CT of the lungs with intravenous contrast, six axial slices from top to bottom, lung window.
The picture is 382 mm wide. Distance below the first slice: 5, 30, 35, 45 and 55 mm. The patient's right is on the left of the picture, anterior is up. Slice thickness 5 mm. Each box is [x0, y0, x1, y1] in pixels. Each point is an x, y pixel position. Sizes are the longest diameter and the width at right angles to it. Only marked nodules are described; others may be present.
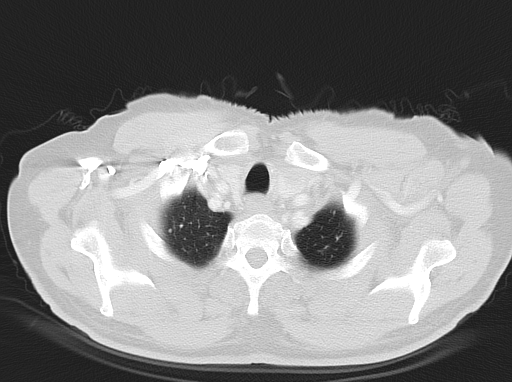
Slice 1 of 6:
A nodule is seen in the right lung, close to the pleura; it measures about 4 by 2 mm on this slice. Distance to the pleura is about 4 mm. Location on the image: (170, 231).
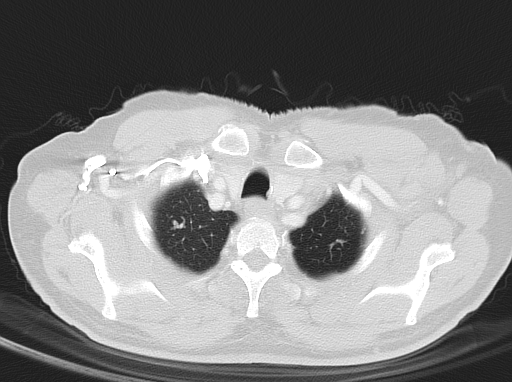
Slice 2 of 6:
This slice shows a nodule of about 6 by 4 mm in the right lung, surrounded by aerated lung. Position: (176, 223).
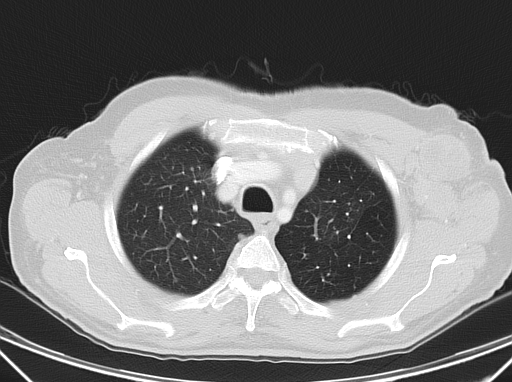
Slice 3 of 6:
This slice shows two pulmonary nodules. (1) Nodule, 6 mm, in the right lung, within [238, 234, 245, 240]. (2) Nodule, 3 mm, in the left upper lung, at (307, 211).
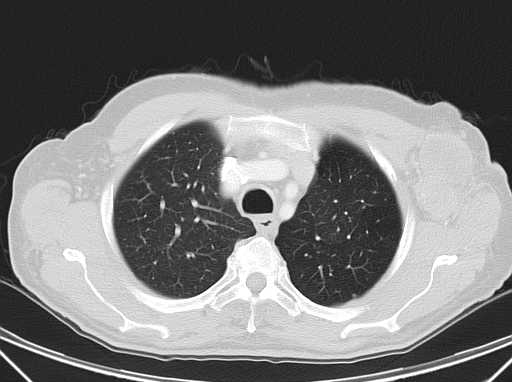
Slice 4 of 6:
This slice shows a nodule of about 4 mm in the left upper lung, posterior, in contact with the chest wall pleura. It lies at (355, 296).
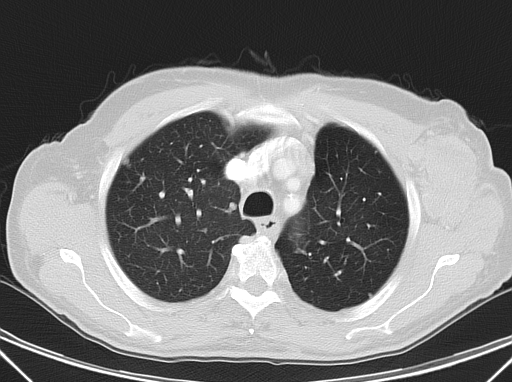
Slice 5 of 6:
Four nodules are seen on this slice. (1) 8 by 6 mm nodule in the right lung, anteriorly, abutting the pleura, within [123, 158, 130, 168]. (2) Nodule, 8 by 6 mm, in the right lung, within [230, 201, 237, 211]. (3) Nodule, 4 mm, in the left upper lung, posteriorly, against the costal pleura, at (370, 294). (4) 4 by 2 mm nodule in the left upper zone, anterior, abutting the pleura, at (376, 152).
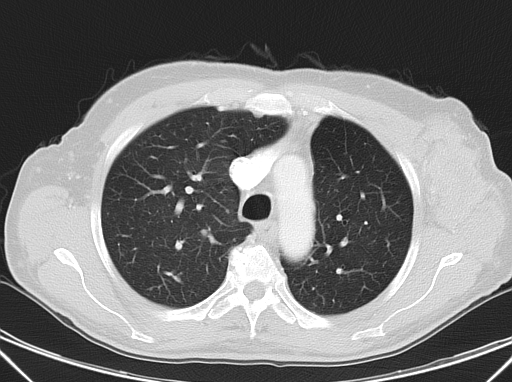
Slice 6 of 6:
Two nodules are seen on this slice. (1) 6 mm nodule in the right lung, within [201, 230, 207, 236]. (2) 4 mm nodule in the right lung, at (234, 240).
Conclusion: These slices show multiple nodules in both lungs.